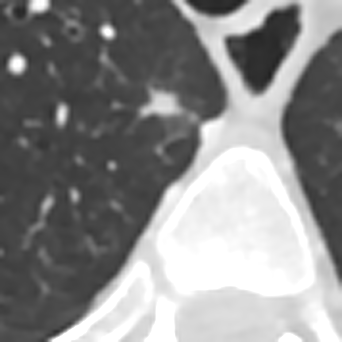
CT of the chest, enlarged transverse slice, lung window settings.
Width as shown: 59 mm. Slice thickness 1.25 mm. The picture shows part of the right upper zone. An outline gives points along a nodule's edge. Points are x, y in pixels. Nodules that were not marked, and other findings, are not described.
- Findings: Solid pulmonary nodule in the upper zone of the right lung, about 0.8 x 0.5 cm.
- Position: Its edge follows 142,110 152,118 187,113 183,101 169,92 152,96.